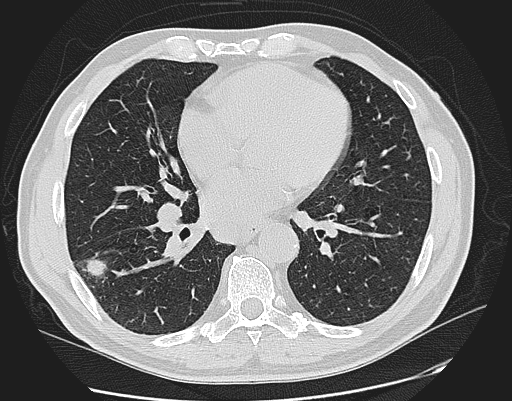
Thoracic CT, non-contrast, five axial slices from top to bottom, lung window.
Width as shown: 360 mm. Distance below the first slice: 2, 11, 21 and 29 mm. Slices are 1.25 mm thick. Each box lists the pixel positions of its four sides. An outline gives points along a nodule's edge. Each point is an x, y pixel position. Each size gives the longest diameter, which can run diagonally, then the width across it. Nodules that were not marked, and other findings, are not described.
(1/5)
This slice shows two pulmonary nodules. (1) Solid nodule, 16 by 12 mm, in the right lung, posteriorly, within left=85, top=260, right=107, bottom=276. (2) 19 by 14 mm solid mass in the mid zone of the right lung, outline (158, 210) (156, 217) (159, 220) (158, 221) (178, 222) (182, 215) (179, 208) (173, 203) (166, 203).
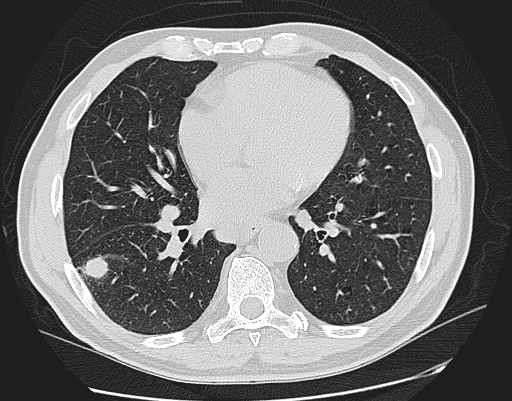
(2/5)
Two nodules are seen on this slice. (1) Solid nodule, 18 by 14 mm, in the right lung, posterior, within left=84, top=257, right=108, bottom=277. (2) Solid mass, 14 by 12 mm, in the right mid lung, outline (162, 209) (161, 217) (164, 219) (173, 220) (177, 218) (180, 214) (179, 209) (171, 205) (167, 205).
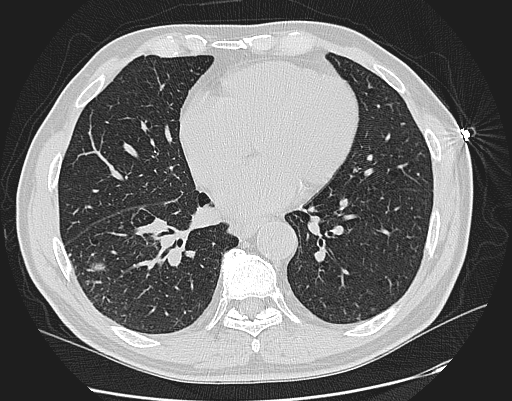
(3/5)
This slice shows a solid nodule of about 10 by 7 mm in the right lung, posteriorly. This slice passes near its lower edge. Location on the image: left=93, top=263, right=106, bottom=270.
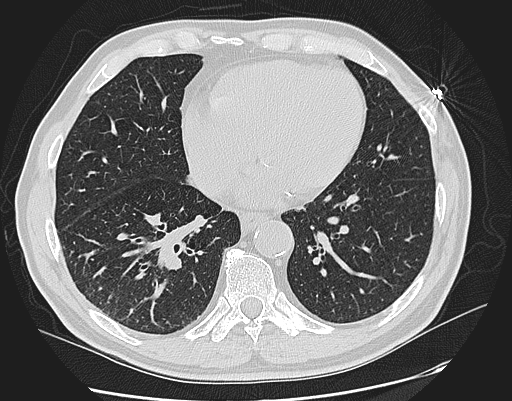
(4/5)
No nodule is recorded at this level.
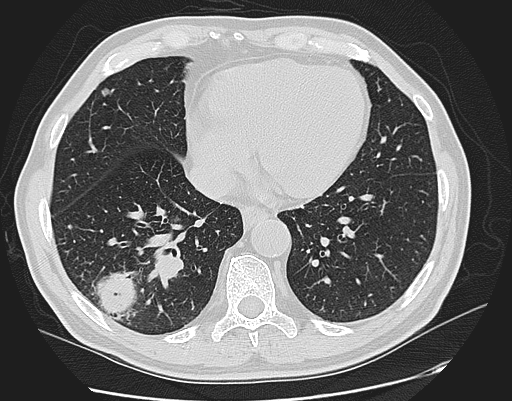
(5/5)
A solid mass is seen in the right lower lung, posterior; it measures about 32 by 30 mm on this slice. It is larger on the slices below. Its outline runs through (108, 274) (95, 284) (95, 290) (103, 306) (108, 311) (117, 313) (125, 312) (134, 307) (137, 302) (137, 293) (129, 276) (125, 273).
Summary: These slices show three lesions in the right lung.